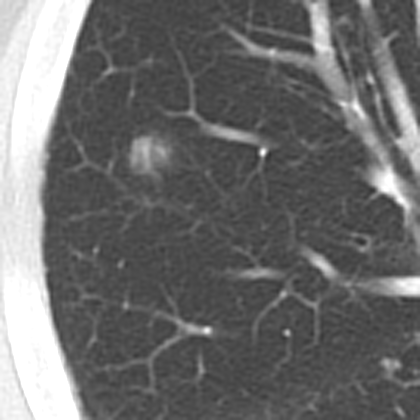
Thoracic CT, three magnified axial slices from top to bottom, lung window.
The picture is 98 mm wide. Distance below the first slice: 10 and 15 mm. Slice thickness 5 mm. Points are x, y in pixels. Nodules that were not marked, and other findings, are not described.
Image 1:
A solid nodule is seen in the lung; it measures about 10 by 10 mm on this slice. It lies at (151, 157).
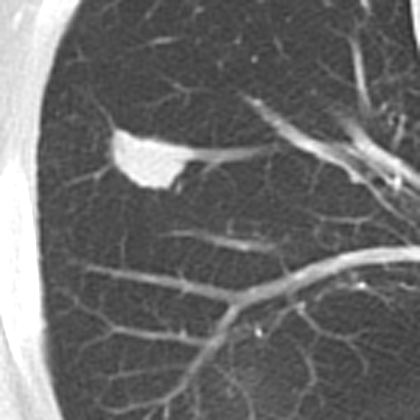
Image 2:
There is a solid nodule in the lung, away from the chest wall, measuring about 19 by 12 mm.
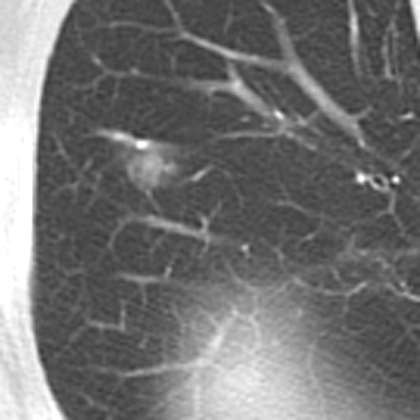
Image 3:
There is a solid nodule in the lung, measuring about 10 by 10 mm.
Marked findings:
Solid nodule in the lung, up to 19 mm on these images.